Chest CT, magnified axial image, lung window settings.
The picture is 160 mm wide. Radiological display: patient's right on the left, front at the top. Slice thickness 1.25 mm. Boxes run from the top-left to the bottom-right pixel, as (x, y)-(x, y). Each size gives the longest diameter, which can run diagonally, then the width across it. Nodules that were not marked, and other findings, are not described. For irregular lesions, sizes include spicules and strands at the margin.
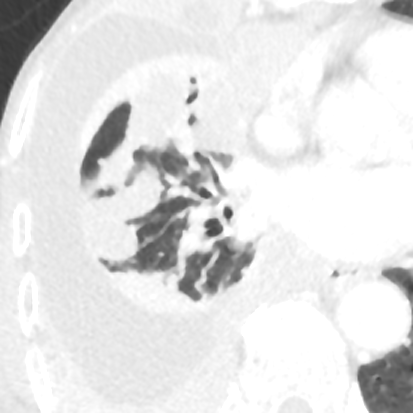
Findings: Solid lesion in the lung, about 7.8 x 2.8 cm. It lies within (87, 76)-(189, 262).
Conclusion: 7.8 cm solid lesion in the lung.